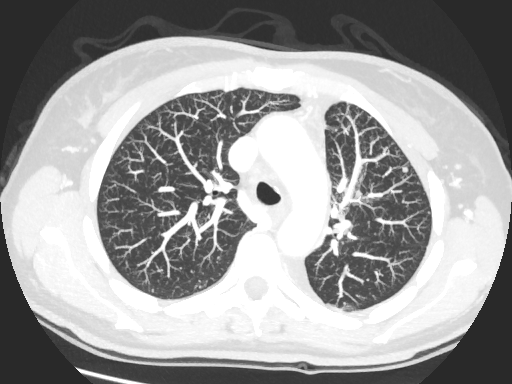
CT of the lungs, contrast-enhanced, axial maximum intensity projection, 10 mm slab, lung window (level -550, width 1400 HU).
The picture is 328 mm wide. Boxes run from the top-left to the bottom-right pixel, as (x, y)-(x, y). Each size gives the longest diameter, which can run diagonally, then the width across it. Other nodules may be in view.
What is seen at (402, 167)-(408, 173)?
Nodule in the left upper lobe, about 5 mm.